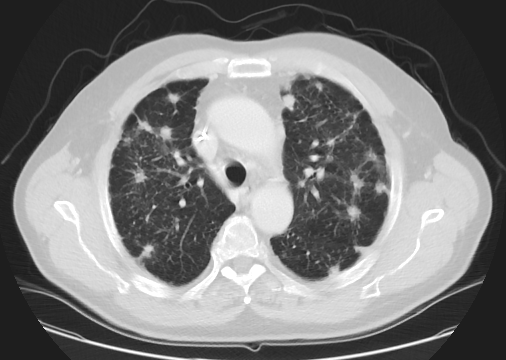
Thoracic CT, six axial slices from top to bottom, lung window settings.
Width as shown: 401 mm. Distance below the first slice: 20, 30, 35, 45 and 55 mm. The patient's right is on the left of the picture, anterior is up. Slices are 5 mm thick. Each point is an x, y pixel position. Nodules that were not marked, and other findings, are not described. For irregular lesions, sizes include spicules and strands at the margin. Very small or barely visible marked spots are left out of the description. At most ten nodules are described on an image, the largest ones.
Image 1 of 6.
Numerous pulmonary nodules are seen on this slice. (1) 1.0 x 1.0 cm lesion in the right lung, at (141, 177). (2) 1.4 x 1.3 cm cluster of touching nodules or irregular nodule in the right lung, at (144, 125). (3) 1.3 x 0.9 cm lung nodule in the right upper zone, posteriorly, subpleural, at (147, 253). (4) Cluster of touching nodules or irregular nodule, 1.3 x 1.2 cm, in the right lung, at (165, 134). (5) Lung nodule, 1.3 x 0.9 cm, in the right upper zone, at (185, 178). (6) 1.4 x 0.9 cm lung nodule in the upper zone of the left lung, anteriorly, against the mediastinum or hilum, at (289, 100). (7) 1.4 x 0.7 cm lung nodule in the upper zone of the left lung, posteriorly, against the costal pleura, at (336, 269). (8) Lung nodule, 1.2 x 1.1 cm, in the left upper zone, away from the chest wall, at (353, 211). (9) 1.4 x 0.9 cm lung nodule in the upper zone of the left lung, surrounded by aerated lung, at (358, 183). (10) 1.2 x 0.9 cm lung nodule in the left upper zone, against the costal pleura, at (381, 187).
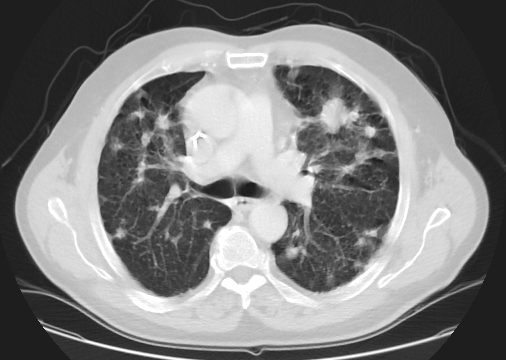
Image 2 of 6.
This slice shows many lesions. (1) Lung nodule, 1.1 x 1.0 cm, in the right lung, peripheral, at (116, 146). (2) 2.2 x 0.8 cm lesion in the right lung, at (142, 167). (3) 1.1 x 0.7 cm lesion in the right lung, at (146, 139). (4) Lung nodule, 1.5 x 1.2 cm, in the right lung, anterior, at (164, 123). (5) Lung nodule, 1.2 x 1.0 cm, in the left lung, posteriorly, at (292, 253). (6) 1.1 x 0.8 cm lung nodule in the left lung, anteriorly, abutting the pleura, at (293, 75). (7) 3.1 x 2.8 cm solid mass in the left lung, anterior, peripheral, at (336, 115). (8) 1.1 x 0.8 cm lung nodule in the left lung, posteriorly, at (358, 263). (9) Cluster of touching nodules or irregular nodule, 2.2 x 1.2 cm, in the left lung, posteriorly, subpleural, at (362, 242). (10) Cluster of touching nodules or irregular nodule, 2.5 x 1.4 cm, in the left lung, anteriorly, peripheral, at (361, 154).
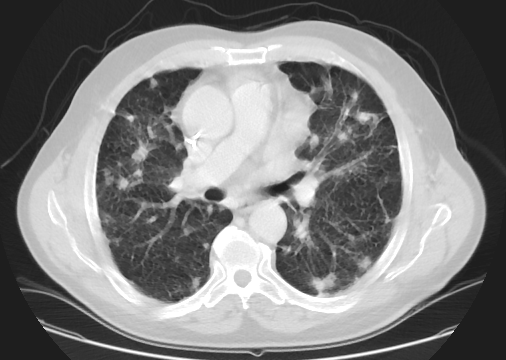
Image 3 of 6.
This slice shows many nodules. (1) Irregular nodule or cluster of touching nodules, 2.4 x 1.4 cm, in the right lung, at (122, 185). (2) Lesion, 0.9 x 0.8 cm, in the right lung, at (138, 172). (3) 2.0 x 1.2 cm lesion in the right lung, at (139, 157). (4) Lung nodule, 0.9 x 0.7 cm, in the mid zone of the right lung, posteriorly, against the mediastinum or hilum, at (196, 281). (5) 1.1 x 0.8 cm lung nodule in the mid zone of the left lung, at (315, 139). (6) Lung nodule, 2.3 x 1.5 cm, in the left mid zone, posterior, in contact with the chest wall pleura, at (322, 285). (7) 1.5 x 0.9 cm irregular nodule or cluster of touching nodules in the left lung, anteriorly, at (327, 86). (8) 0.8 x 0.8 cm lung nodule in the left mid zone, away from the chest wall, at (343, 136). (9) 1.5 x 1.1 cm lung nodule in the left lung, posteriorly, against the costal pleura, at (364, 265). (10) 2.0 x 1.4 cm solid lung nodule in the left lung, anteriorly, at (367, 119).
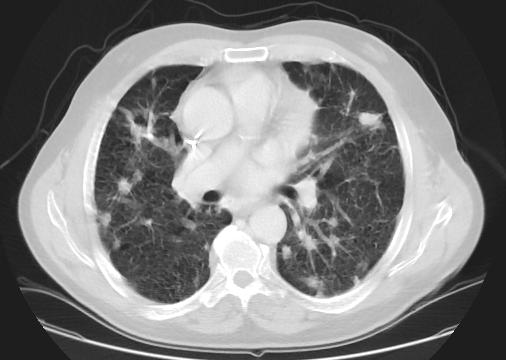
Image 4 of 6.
This slice shows many lesions. (1) Lung nodule, 1.3 x 1.0 cm, in the right mid zone, abutting the pleura, at (104, 220). (2) 0.9 x 0.9 cm lung nodule in the right mid zone, posteriorly, close to the pleura, at (116, 244). (3) Lesion, 2.5 x 1.3 cm, in the right lung, subpleural, at (124, 185). (4) Group of merging nodules or irregular mass, 3.4 x 1.2 cm, in the right lung, peripheral, at (137, 131). (5) Lung nodule, 1.1 x 0.6 cm, in the right mid lung, anterior, close to the pleura, at (154, 82). (6) 1.1 x 0.8 cm lung nodule in the left mid zone, posterior, at (286, 251). (7) Cluster of touching nodules or irregular nodule, 1.2 x 0.8 cm, in the left mid zone, abutting the mediastinal or hilar structures, at (298, 221). (8) Cluster of touching nodules or irregular nodule, 2.0 x 1.1 cm, in the mid zone of the left lung, posteriorly, at (309, 243). (9) Lung nodule, 1.3 x 1.0 cm, in the mid zone of the left lung, posteriorly, at (313, 281). (10) Solid lung nodule, 2.3 x 1.6 cm, in the left lung, anteriorly, at (371, 120).
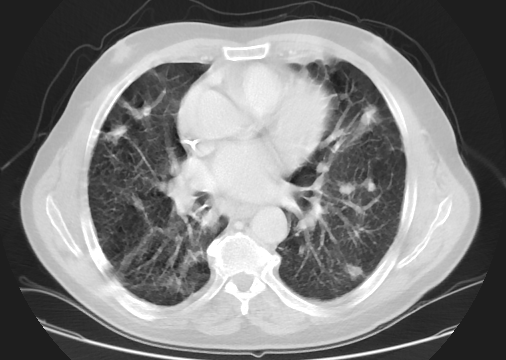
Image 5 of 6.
This slice shows at least nine nodules. (1) Lesion, 2.0 x 1.4 cm, in the right lung, at (113, 136). (2) Lesion, 2.0 x 1.3 cm, in the right lung, at (135, 111). (3) Lung nodule, 0.7 x 0.5 cm, in the mid zone of the left lung, posteriorly, abutting the mediastinal or hilar structures, at (301, 250). (4) 1.8 x 1.5 cm lung nodule in the left mid zone, posterior, against the mediastinum or hilum, at (310, 223). (5) Cluster of touching nodules or irregular nodule, 2.3 x 1.2 cm, in the left mid zone, at (320, 182). (6) Lung nodule, 0.8 x 0.6 cm, in the left mid lung, anterior, at (343, 96). (7) 1.5 x 1.3 cm lung nodule in the mid zone of the left lung, posterior, peripheral, at (354, 271). (8) Cluster of touching nodules or irregular nodule, 2.9 x 1.2 cm, in the mid zone of the left lung, away from the chest wall, at (349, 188). (9) Solid lung nodule, 2.0 x 1.4 cm, in the left lung, anterior, at (367, 118).
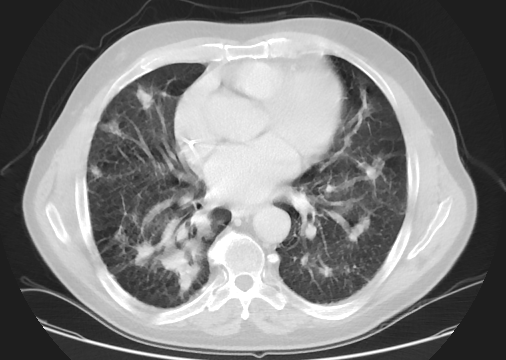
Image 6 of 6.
At least nine lesions are seen on this slice. (1) Lung nodule, 1.2 x 0.9 cm, in the right lung, close to the pleura, at (98, 172). (2) 1.9 x 1.3 cm lesion in the right lung, at (113, 127). (3) 4.0 x 2.5 cm irregular mass or group of merging nodules in the right lung, posteriorly, at (146, 251). (4) Lesion, 1.7 x 1.3 cm, in the right lung, at (147, 100). (5) Group of merging nodules or irregular mass, 6.2 x 3.8 cm, in the right lung, posterior, at (180, 250). (6) 1.0 x 0.6 cm lung nodule in the left lung, posteriorly, at (304, 261). (7) 1.0 x 0.7 cm lung nodule in the left lung, posterior, away from the chest wall, at (328, 272). (8) Lung nodule, 2.7 x 1.2 cm, in the left lung, away from the chest wall, at (358, 229). (9) 1.9 x 1.1 cm lung nodule in the left lung, at (374, 172).
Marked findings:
Multiple pulmonary lesions in both lungs.